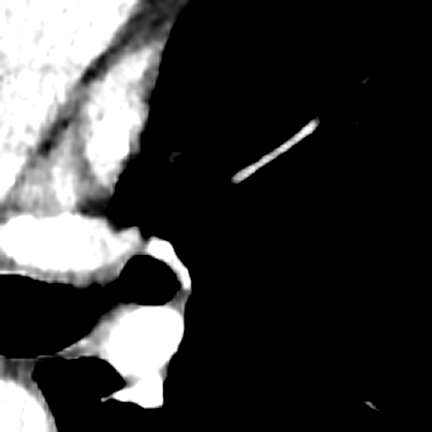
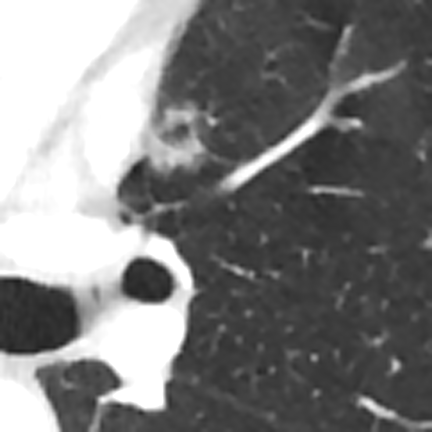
CT of the chest, multiplanar views of a nodule.
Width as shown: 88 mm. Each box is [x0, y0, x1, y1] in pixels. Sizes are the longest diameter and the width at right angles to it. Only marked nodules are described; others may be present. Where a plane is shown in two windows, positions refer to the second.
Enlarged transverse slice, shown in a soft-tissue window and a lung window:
This slice shows a subsolid nodule of about 16 by 13 mm in the lung, abutting the mediastinal or hilar structures. Its bounding box is [150, 104, 210, 174].
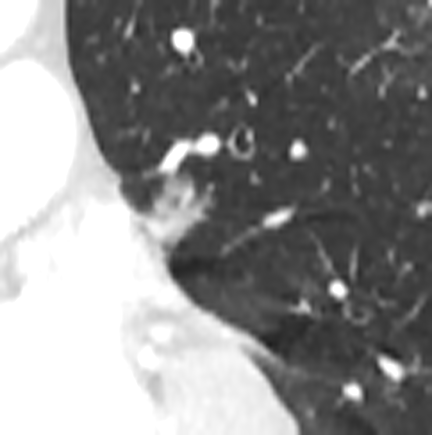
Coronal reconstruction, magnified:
A subsolid nodule is seen in the lung; it measures about 14 by 11 mm on this plane. Location on the image: [149, 178, 209, 238].
Conclusion: Subsolid nodule in the lung. It is 16 by 13 mm at its widest and spans 12 mm craniocaudally.